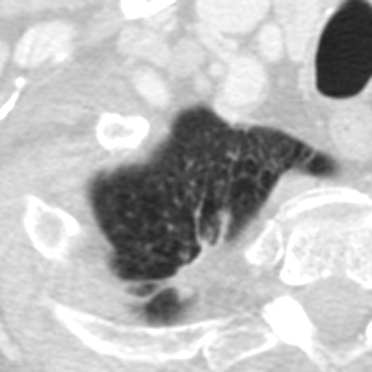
CT of the lungs, eight enlarged axial slices from top to bottom, lung window (level -450, width 1500 HU).
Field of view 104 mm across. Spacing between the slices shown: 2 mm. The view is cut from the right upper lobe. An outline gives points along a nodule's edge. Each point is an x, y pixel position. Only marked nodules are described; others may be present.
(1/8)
This slice shows an irregularly shaped solid nodule of about 23 by 12 mm in the right upper lobe. It is dense throughout, with no ground-glass part. Its outline runs through 231,244 223,239 217,243 203,241 202,251 163,283 163,287 184,298 192,297 228,256.
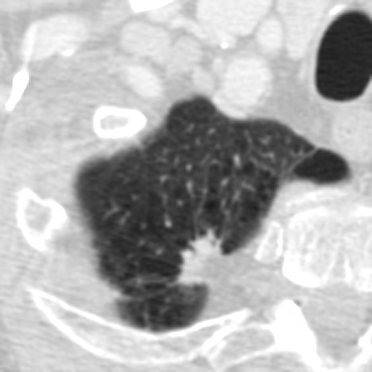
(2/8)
It measures about 18 by 10 mm on this slice. Outline: 212,230 191,244 193,250 182,253 184,262 178,284 198,286 206,282 208,267 222,255 222,243.
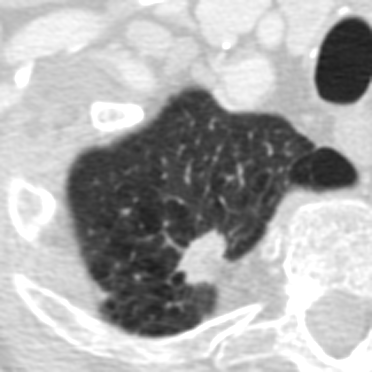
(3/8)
About 18 by 14 mm here. Its outline runs through 217,230 192,241 177,269 186,274 189,286 214,286 233,267 222,256 226,241.
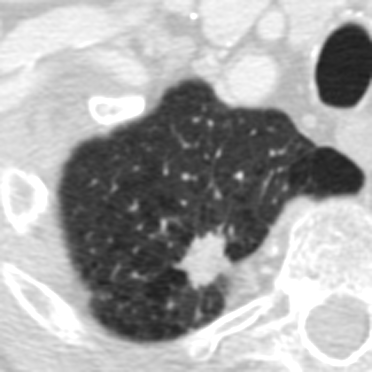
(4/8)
At this level it is about 18 by 14 mm. Its edge follows 223,234 210,232 202,239 195,237 186,258 178,266 188,274 195,290 210,288 219,277 231,274 224,255 228,239.
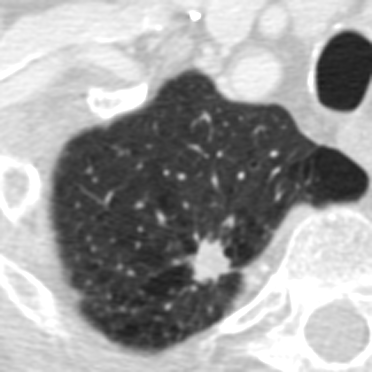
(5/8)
About 14 by 12 mm here. Its outline runs through 205,239 189,260 191,272 201,284 216,284 221,277 231,273 231,258 224,253 219,239 213,242.
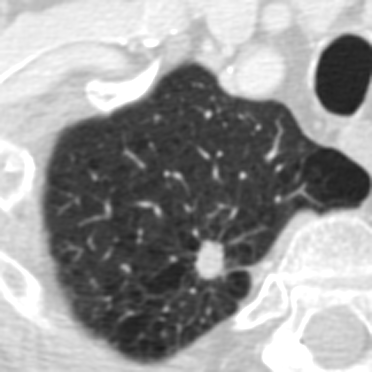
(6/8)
About 12 by 9 mm here. Its outline runs through 205,239 197,258 197,272 203,279 212,281 224,274 224,247.
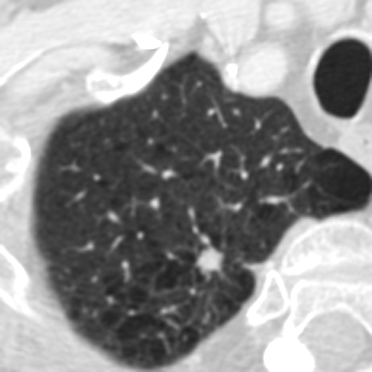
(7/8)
About 8 mm here. It is larger on the slices above. Its outline runs through 202,251 197,262 204,274 219,272 224,254 214,248.
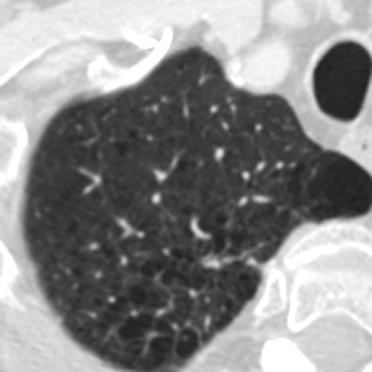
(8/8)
The nodule measures about 6 mm here. It is larger on the slices above. Outline: 202,260 208,270 219,270 222,266 215,253.
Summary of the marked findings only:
Solid nodule in the right upper lobe, up to 23 mm on these images.